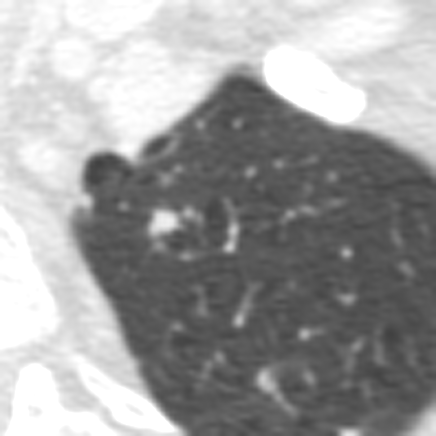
CT of the chest, magnified transverse slice, lung window (level -600, width 1600 HU).
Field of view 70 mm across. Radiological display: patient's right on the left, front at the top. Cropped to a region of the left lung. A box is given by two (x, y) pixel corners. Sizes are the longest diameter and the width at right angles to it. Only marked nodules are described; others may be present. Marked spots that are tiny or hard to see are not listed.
Nodule in the left lung, about 6 x 4 mm. Its bounding box is (150, 211)-(180, 237).